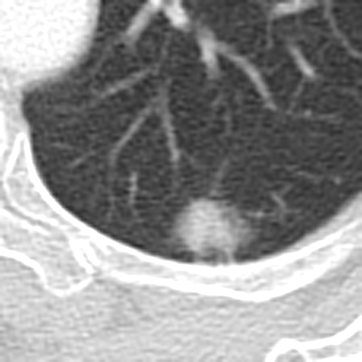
CT of the lungs, enlarged axial image, lung window.
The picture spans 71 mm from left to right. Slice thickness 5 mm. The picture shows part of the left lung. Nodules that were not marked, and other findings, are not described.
Description: Solid lung nodule in the left lung, abutting the pleura, about 14 by 12 mm.